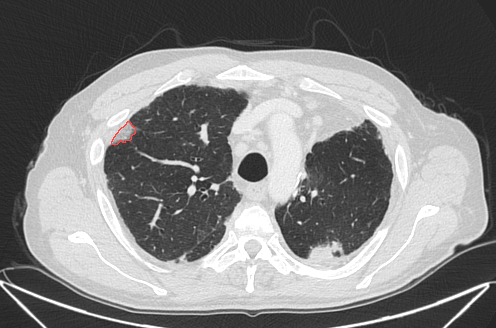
Chest CT, contrast-enhanced, transverse slice, lung window.
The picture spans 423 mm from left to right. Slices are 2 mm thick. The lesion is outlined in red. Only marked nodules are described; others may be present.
Findings: This slice shows a nodule of about 23 x 13 mm in the upper zone of the right lung, anterior, in contact with the chest wall pleura.